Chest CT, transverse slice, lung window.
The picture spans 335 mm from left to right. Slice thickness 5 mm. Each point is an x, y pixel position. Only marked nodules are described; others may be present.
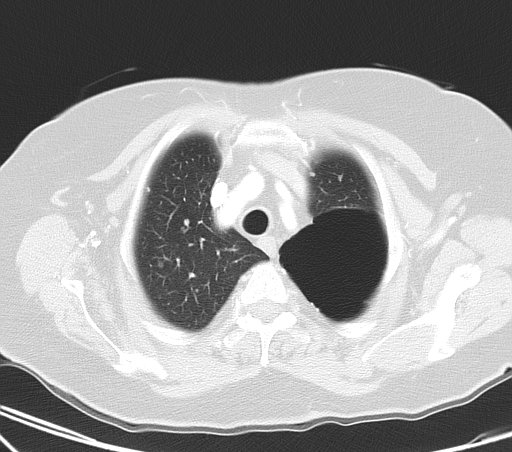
At least five nodules are seen on this slice. (1) 0.4 x 0.3 cm pulmonary nodule in the right apical lung, at (159, 264). (2) Cluster of touching nodules or irregular nodule, 0.8 x 0.4 cm, in the right apical zone, surrounded by aerated lung, at (186, 222). (3) 0.3 x 0.2 cm pulmonary nodule in the right apical zone, posterior, away from the chest wall, at (197, 290). (4) 0.4 x 0.3 cm pulmonary nodule in the apical zone of the left lung, anteriorly, abutting the mediastinal or hilar structures, at (313, 174). (5) Pulmonary nodule, 0.4 x 0.3 cm, in the left apical lung, anteriorly, at (340, 178).